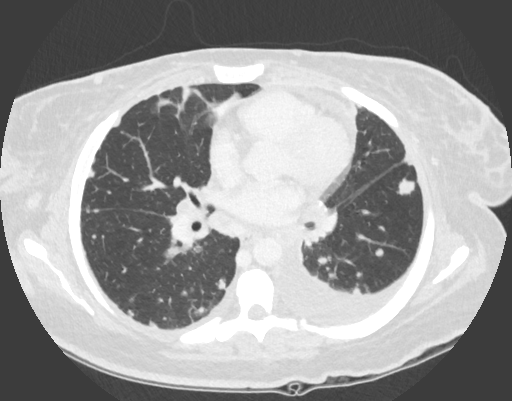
Chest CT, axial image, lung window settings.
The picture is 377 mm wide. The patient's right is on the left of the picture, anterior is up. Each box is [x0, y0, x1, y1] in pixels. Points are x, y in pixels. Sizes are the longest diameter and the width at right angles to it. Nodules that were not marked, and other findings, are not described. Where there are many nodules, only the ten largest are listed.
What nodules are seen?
Numerous pulmonary nodules are seen on this slice. (1) Nodule, 7 by 4 mm, in the right mid zone, abutting the pleura, within [88, 169, 94, 178]. (2) 10 by 4 mm nodule in the right lung, posteriorly, in contact with the chest wall pleura, within [126, 307, 135, 316]. (3) 8 by 5 mm nodule in the right lung, posteriorly, within [148, 321, 158, 328]. (4) Nodule, 5 mm, in the right mid lung, posteriorly, at (183, 292). (5) Nodule, 7 mm, in the right lung, posteriorly, within [218, 279, 226, 288]. (6) Nodule, 11 by 6 mm, in the left lung, posterior, close to the pleura, within [318, 255, 332, 264]. (7) 6 by 4 mm nodule in the left lung, posterior, at (357, 292). (8) 5 mm nodule in the left lung, posterior, close to the pleura, at (359, 276). (9) Nodule, 7 mm, in the left lung, posterior, away from the chest wall, within [376, 249, 384, 257]. (10) Nodule, 16 by 13 mm, in the left lung, within [399, 177, 416, 196].